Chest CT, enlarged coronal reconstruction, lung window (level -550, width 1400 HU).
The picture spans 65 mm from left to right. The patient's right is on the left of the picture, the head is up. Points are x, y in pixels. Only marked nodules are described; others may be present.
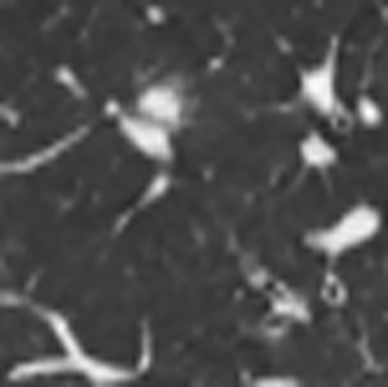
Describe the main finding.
There is a solid nodule in the lung, measuring about 7 mm.
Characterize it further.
It is of uniform soft-tissue density and hides the vessels within it.
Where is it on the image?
Location on the image: (165, 106).